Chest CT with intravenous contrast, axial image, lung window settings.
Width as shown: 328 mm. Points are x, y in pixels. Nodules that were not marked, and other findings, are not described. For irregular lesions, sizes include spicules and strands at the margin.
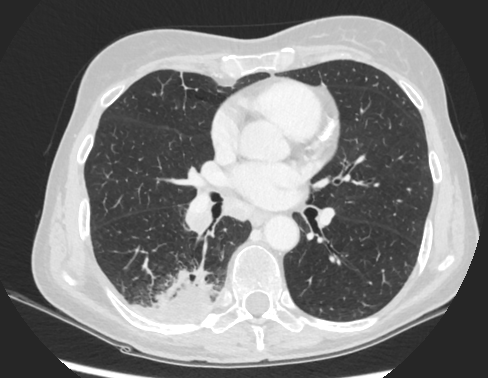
Findings: There is a mass in the right mid lung, posteriorly, measuring about 66 x 40 mm. It lies at (188, 297).